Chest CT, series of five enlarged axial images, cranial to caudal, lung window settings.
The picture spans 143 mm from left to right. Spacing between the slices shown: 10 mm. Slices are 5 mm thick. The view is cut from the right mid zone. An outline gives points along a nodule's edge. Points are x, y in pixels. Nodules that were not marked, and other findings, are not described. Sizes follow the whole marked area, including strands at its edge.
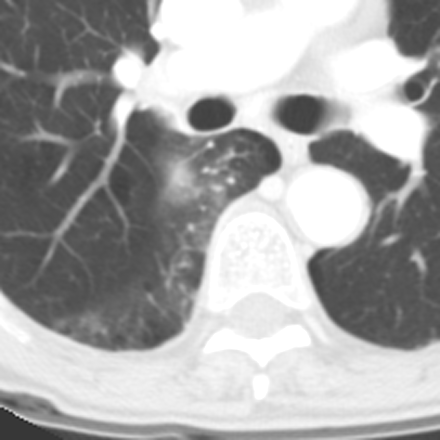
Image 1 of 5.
There is a solid mass in the right mid zone, measuring about 17 by 14 mm. Its edge follows (189, 156) (172, 156) (165, 163) (167, 182) (161, 198) (170, 205) (184, 203) (201, 192).
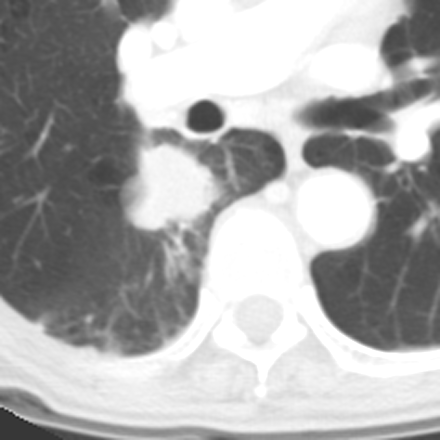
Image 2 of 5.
It measures about 35 by 32 mm on this slice. Its outline runs through (140, 142) (134, 151) (134, 172) (119, 190) (121, 210) (134, 226) (144, 231) (167, 227) (193, 229) (224, 196) (224, 184) (208, 167) (179, 148) (152, 145) (147, 140).
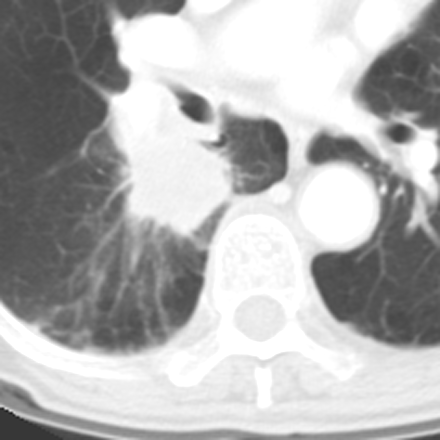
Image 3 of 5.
About 47 by 40 mm here. It is of uniform soft-tissue density and hides the vessels within it. Its edge follows (112, 119) (108, 132) (126, 157) (119, 171) (132, 185) (128, 224) (135, 231) (155, 227) (177, 240) (200, 233) (233, 189) (231, 157) (174, 137) (140, 141).
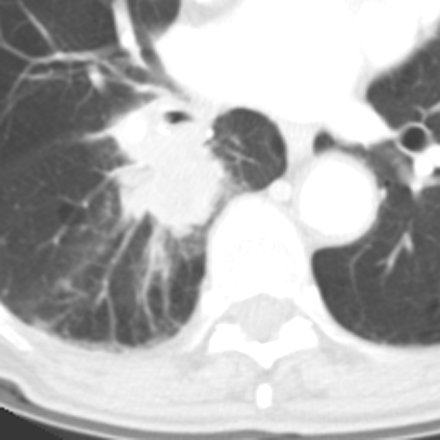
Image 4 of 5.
About 47 by 39 mm here. Its outline runs through (113, 126) (111, 138) (129, 160) (108, 171) (124, 199) (124, 224) (150, 216) (179, 240) (243, 188) (216, 157) (211, 132) (196, 124) (166, 126) (150, 116) (143, 139).
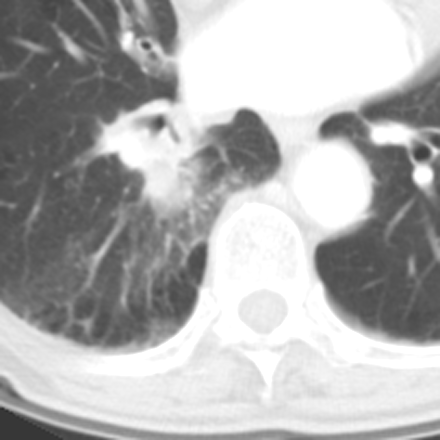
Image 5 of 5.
It measures about 31 by 25 mm on this slice. Its outline runs through (134, 131) (114, 150) (141, 172) (141, 198) (149, 204) (152, 215) (157, 220) (170, 220) (192, 200) (203, 162) (191, 145) (176, 143) (163, 132).
IMPRESSION: Solid mass in the right mid lung, up to 47 mm on these images. A lung mass over 3 cm is treated as cancer until proven otherwise and usually needs PET/CT and tissue sampling.